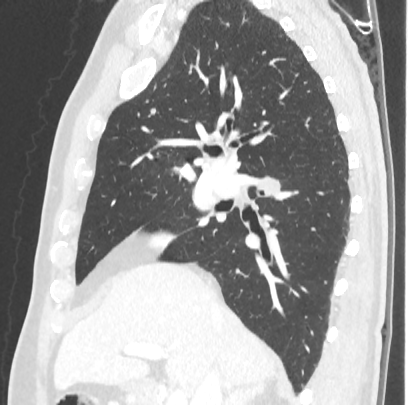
Chest CT with intravenous contrast, sagittal reformatted image, lung window settings.
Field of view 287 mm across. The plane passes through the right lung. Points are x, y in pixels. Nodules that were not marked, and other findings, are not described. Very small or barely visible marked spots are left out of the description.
FINDINGS: A lung nodule is seen in the upper zone of the right lung, anteriorly; it measures about 5 mm on this plane. Position: (153, 112).
Summary: 5 mm lung nodule in the right upper zone.